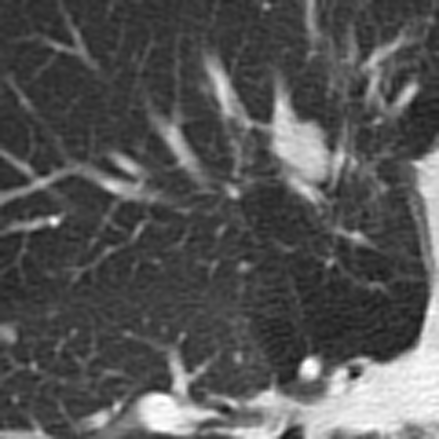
CT of the chest, targeted transverse slice, lung window.
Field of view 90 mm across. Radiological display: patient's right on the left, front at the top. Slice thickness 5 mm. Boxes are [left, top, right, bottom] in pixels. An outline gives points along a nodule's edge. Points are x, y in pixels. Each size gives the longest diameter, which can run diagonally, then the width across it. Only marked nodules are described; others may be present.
Two nodules are seen on this slice. (1) Nodule, 4 mm, within [4, 326, 17, 346]. (2) Solid nodule, 14 x 10 mm, surrounded by aerated lung, outline 283,125 278,134 283,164 306,182 323,178 328,173 328,151 320,132 302,122.